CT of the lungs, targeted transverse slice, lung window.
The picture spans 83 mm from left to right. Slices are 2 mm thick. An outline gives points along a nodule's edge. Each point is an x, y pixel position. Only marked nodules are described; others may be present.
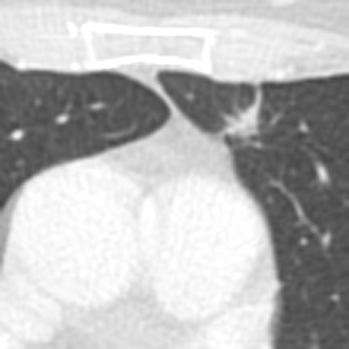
{"findings": "There is a solid nodule in the lung, measuring about 14 x 8 mm.", "position": "Its outline runs through 261,92 221,132 223,138 234,142 258,139 262,131."}